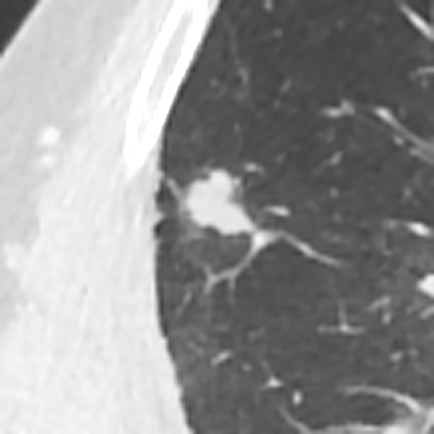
Chest CT, enlarged axial image, lung window.
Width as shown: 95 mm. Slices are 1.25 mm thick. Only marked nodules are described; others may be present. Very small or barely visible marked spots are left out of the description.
There is a solid nodule in the lung, measuring about 14 by 10 mm. It is dense throughout, with no ground-glass part.